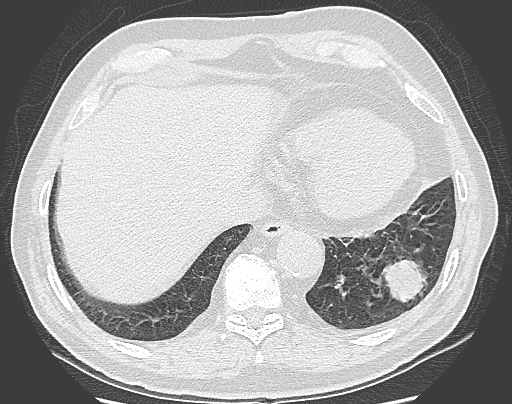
Thoracic CT, axial slice, lung window (level -600, width 1600 HU).
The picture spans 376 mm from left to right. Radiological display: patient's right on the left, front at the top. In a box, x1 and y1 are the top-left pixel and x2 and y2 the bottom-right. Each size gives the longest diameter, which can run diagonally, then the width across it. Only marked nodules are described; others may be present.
There is a solid mass in the left lower lobe, measuring about 32 x 32 mm. It is dense throughout, with no ground-glass part. Position: x1=382 y1=261 x2=423 y2=302.